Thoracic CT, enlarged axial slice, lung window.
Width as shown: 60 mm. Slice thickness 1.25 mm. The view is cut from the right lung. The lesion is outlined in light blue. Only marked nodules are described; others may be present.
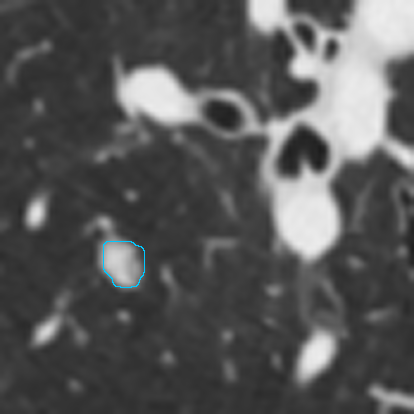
There is a solid nodule in the right lung, away from the chest wall, measuring about 7 mm. It is of uniform soft-tissue density and hides the vessels within it.